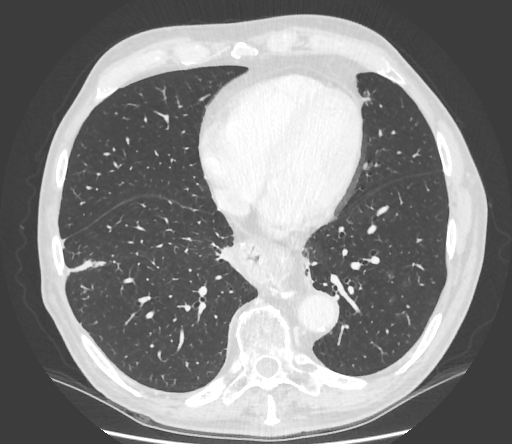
Chest CT, axial image, lung window settings.
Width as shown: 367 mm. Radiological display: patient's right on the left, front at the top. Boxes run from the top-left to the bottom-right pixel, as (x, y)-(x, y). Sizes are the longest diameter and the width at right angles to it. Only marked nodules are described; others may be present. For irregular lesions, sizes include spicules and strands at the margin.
{"findings": "Irregular nodule or cluster of touching nodules in the right lower lobe, about 17 x 14 mm. It is larger on the slices below.", "position": "(215, 246)-(235, 265)."}